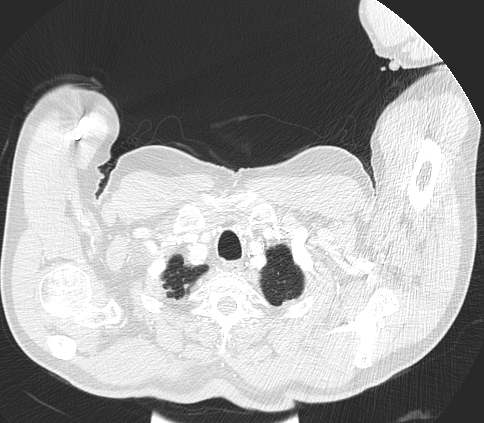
Thoracic CT, contrast-enhanced, series of five axial images, cranial to caudal, lung window settings.
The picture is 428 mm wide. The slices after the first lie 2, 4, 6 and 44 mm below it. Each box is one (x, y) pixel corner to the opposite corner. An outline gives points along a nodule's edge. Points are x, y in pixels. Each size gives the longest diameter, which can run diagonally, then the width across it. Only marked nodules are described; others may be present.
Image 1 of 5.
Pulmonary nodule in the right upper zone, posteriorly, about 7 x 5 mm. Position: (186, 286).
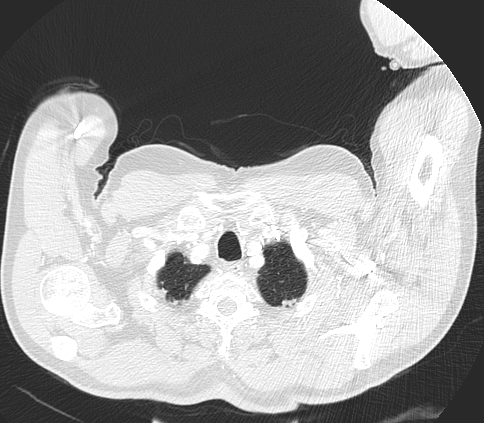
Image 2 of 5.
This slice shows two pulmonary nodules. (1) 12 x 8 mm pulmonary nodule in the upper zone of the right lung, posterior, in contact with the chest wall pleura, within (159, 288) to (167, 300). (2) 13 x 5 mm pulmonary nodule in the left upper zone, posterior, against the costal pleura, outline 296,299 290,301 283,301 282,303 283,305 289,305 294,303 296,301.
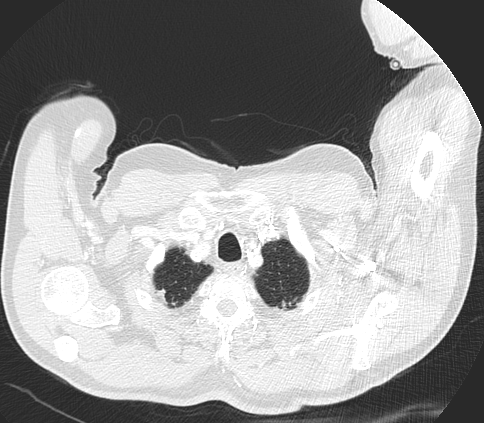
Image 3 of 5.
At least four nodules are seen on this slice. (1) Irregular nodule or cluster of touching nodules, 15 x 8 mm, in the right upper zone, posteriorly, abutting the pleura, within (157, 290) to (168, 303). (2) 3 mm pulmonary nodule in the right upper zone, posteriorly, at (173, 304). (3) 7 x 4 mm pulmonary nodule in the upper zone of the left lung, posteriorly, at (284, 304). (4) Pulmonary nodule, 4 mm, in the left upper zone, posteriorly, at (290, 304).
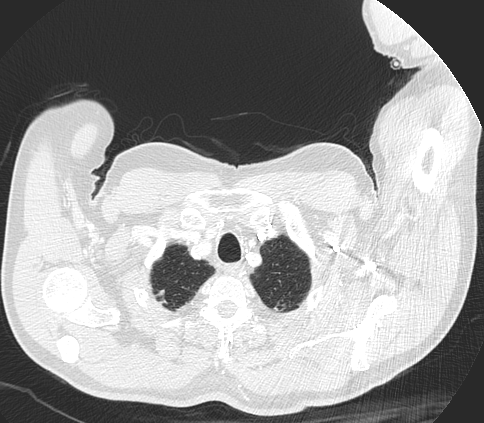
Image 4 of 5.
Pulmonary nodule in the right upper lung, posterior, about 7 x 4 mm. Its bounding box is (158, 290) to (164, 295).
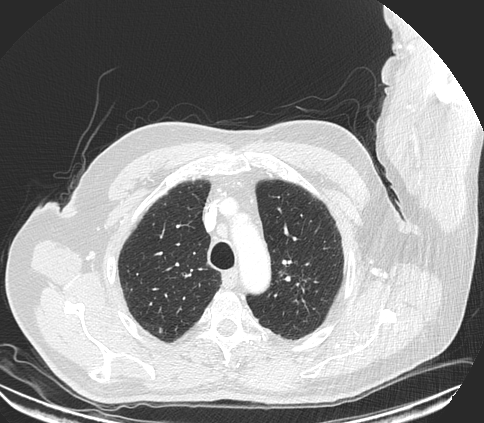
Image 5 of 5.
There is a pulmonary nodule in the right upper lung, posterior, subpleural, measuring about 6 mm. Location on the image: (161, 330).
IMPRESSION: Multiple pulmonary nodules in both lungs.